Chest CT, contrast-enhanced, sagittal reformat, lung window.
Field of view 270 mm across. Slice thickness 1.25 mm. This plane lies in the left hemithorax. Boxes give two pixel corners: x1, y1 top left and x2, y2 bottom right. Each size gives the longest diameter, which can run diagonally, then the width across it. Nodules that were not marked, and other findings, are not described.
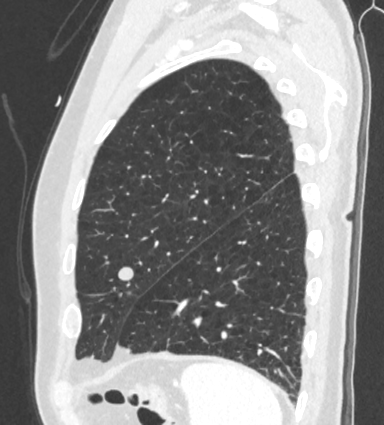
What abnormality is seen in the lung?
There is a solid pulmonary nodule in the left lower zone, anterior, measuring about 10 x 8 mm.
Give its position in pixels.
Its bounding box is x1=120 y1=267 x2=132 y2=279.